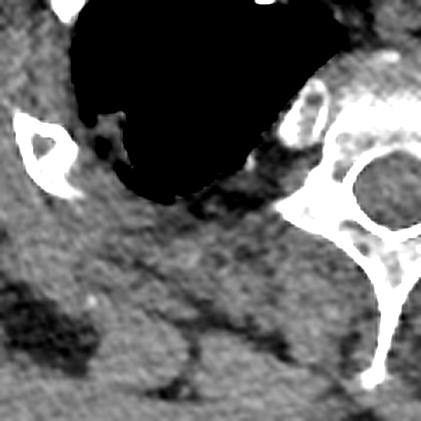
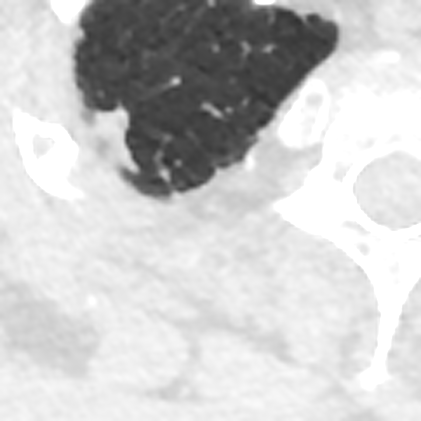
CT of the lungs, enlarged transverse slice, shown in a soft-tissue window and a lung window.
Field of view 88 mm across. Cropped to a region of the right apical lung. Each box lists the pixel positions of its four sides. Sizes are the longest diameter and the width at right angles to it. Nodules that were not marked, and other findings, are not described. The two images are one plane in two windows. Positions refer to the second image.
Description: There is a solid lesion in the right apical lung, in contact with the chest wall pleura, measuring about 17 x 9 mm. It is of uniform soft-tissue density and hides the vessels within it. It lies within left=90, top=108, right=142, bottom=173.
Conclusion: Right apical lung: solid lesion, 17 mm.